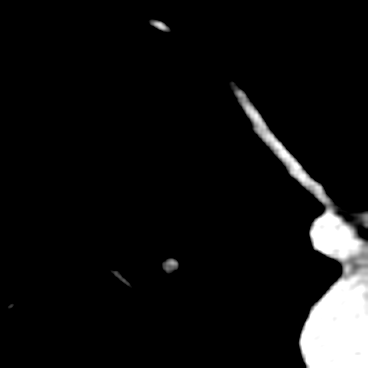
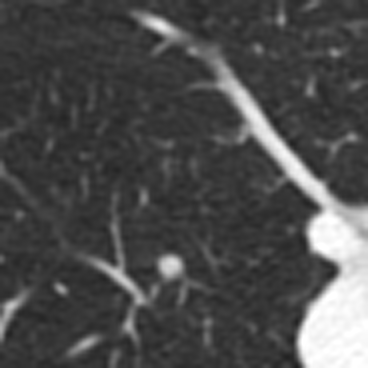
CT of the chest, multiplanar views of a lung nodule.
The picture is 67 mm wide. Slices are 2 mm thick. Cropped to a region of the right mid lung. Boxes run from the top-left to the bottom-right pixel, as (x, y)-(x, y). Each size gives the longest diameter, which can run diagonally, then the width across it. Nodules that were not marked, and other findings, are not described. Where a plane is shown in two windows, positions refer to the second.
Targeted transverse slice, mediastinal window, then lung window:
Lung nodule in the right mid lung, away from the chest wall, about 6 mm. Position: (160, 256)-(187, 283).
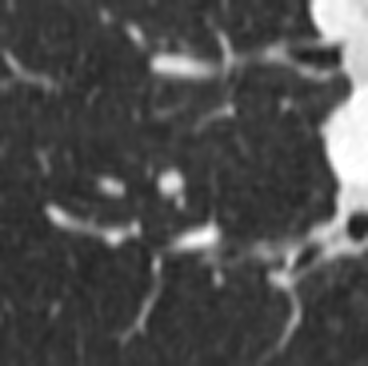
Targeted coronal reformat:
About 6 mm here. Position: (160, 169)-(187, 196).
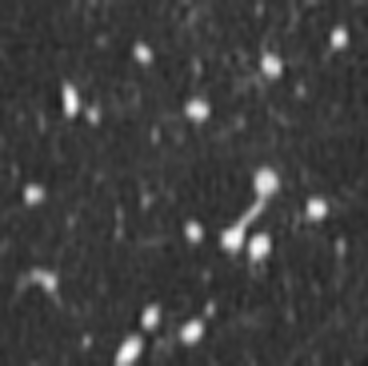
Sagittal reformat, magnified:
At this level it is about 6 mm. Location on the image: (256, 169)-(281, 196).
IMPRESSION: Lung nodule in the right mid zone. It has a volume of about 91 mm³ and a craniocaudal extent of 5 mm.